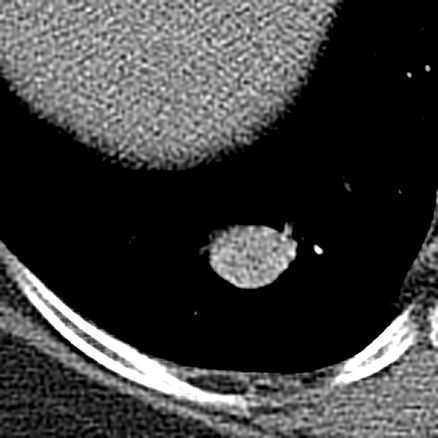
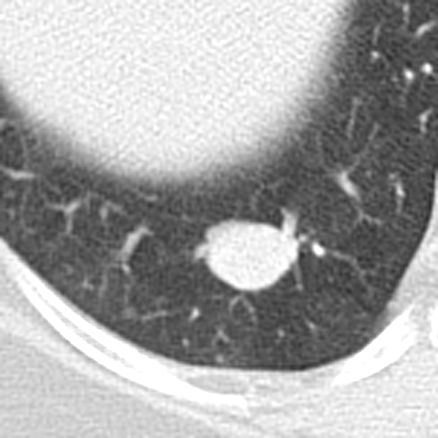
Thoracic CT, axial image, magnified, mediastinal window, then lung window.
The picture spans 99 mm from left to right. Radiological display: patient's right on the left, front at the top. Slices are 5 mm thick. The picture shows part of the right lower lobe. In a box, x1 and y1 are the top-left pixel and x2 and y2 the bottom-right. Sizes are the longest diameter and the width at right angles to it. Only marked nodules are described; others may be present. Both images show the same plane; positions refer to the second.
- Findings: This slice shows a solid nodule of about 22 x 17 mm in the right lower lobe, surrounded by aerated lung.
- Appearance: It is of uniform soft-tissue density and hides the vessels within it. It is of soft-tissue attenuation, about 20 HU.
- Position: Its bounding box is x1=203 y1=223 x2=301 y2=292.
- Impression: 22 mm solid nodule in the right lower lobe.